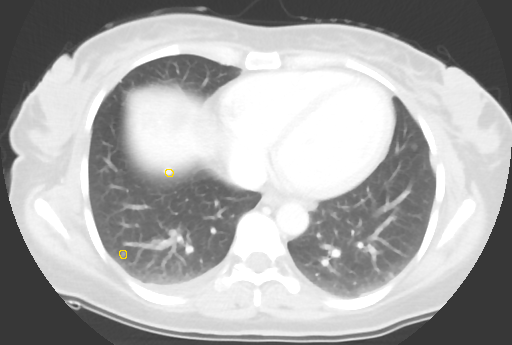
CT of the lungs, contrast-enhanced, axial image, lung window settings.
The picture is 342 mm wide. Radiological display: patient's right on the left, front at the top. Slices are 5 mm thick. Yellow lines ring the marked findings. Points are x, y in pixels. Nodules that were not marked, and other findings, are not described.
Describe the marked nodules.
This slice shows two pulmonary nodules. (1) 5 mm nodule in the right basal lung, posterior, subpleural, at (123, 254). (2) Nodule, 5 mm, in the basal zone of the right lung, at (168, 172).